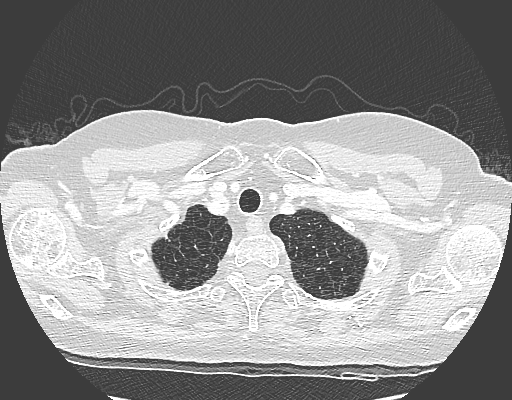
Chest CT, series of five axial images, cranial to caudal, lung window settings.
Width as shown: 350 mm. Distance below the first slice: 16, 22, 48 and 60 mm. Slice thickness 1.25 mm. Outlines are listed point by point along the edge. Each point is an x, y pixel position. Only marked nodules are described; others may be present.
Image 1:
No marked nodule on this slice.
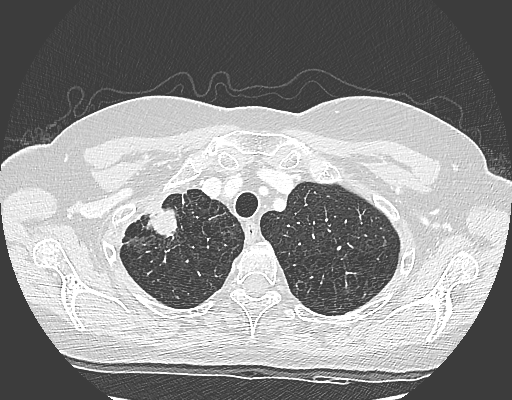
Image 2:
This slice shows a solid mass of about 23 x 22 mm in the right lung. This slice passes near its upper edge. Outline: (173, 208) (158, 210) (150, 215) (151, 219) (147, 225) (148, 230) (155, 231) (166, 238) (173, 236) (171, 232) (175, 231) (177, 226).
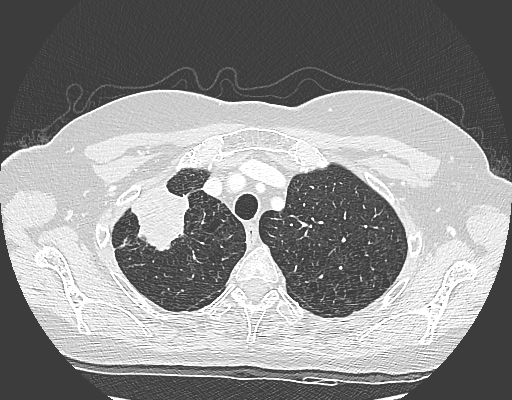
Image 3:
This slice shows a solid mass of about 46 x 39 mm in the right lung. Outline: (164, 185) (138, 198) (132, 207) (139, 220) (139, 236) (159, 251) (168, 249) (173, 241) (182, 236) (183, 218) (189, 207) (189, 200) (185, 195) (182, 198) (173, 194).
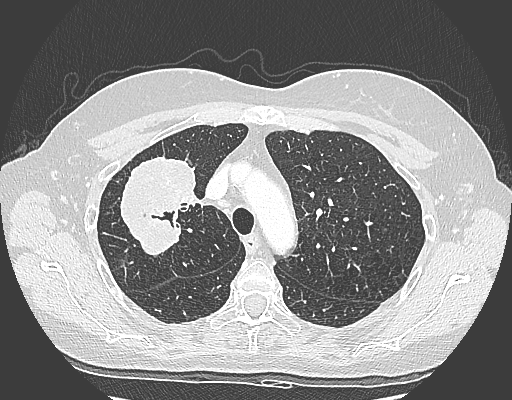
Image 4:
This slice shows a solid mass of about 68 x 54 mm in the right lung. Outline: (183, 161) (144, 162) (126, 185) (122, 219) (149, 254) (167, 250) (179, 234) (178, 213) (173, 215) (173, 228) (152, 214) (175, 211) (183, 201) (203, 204) (193, 192) (194, 168).
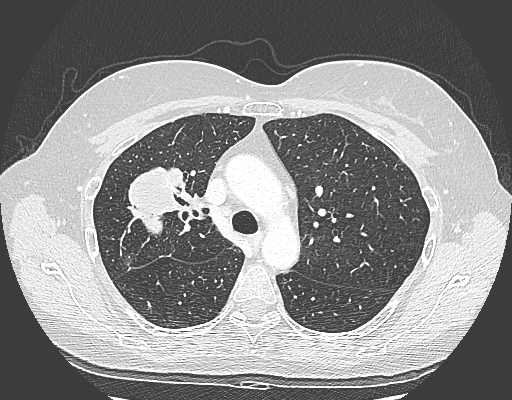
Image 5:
This slice shows a solid mass of about 48 x 38 mm in the right lung. It is larger on the slices above. Its edge follows (178, 169) (168, 172) (156, 168) (136, 178) (130, 186) (128, 210) (149, 233) (161, 231) (160, 217) (165, 212) (181, 208) (173, 199) (173, 194) (178, 194) (175, 188) (184, 188).
Impression: Solid mass in the right lung, up to 68 mm on these images.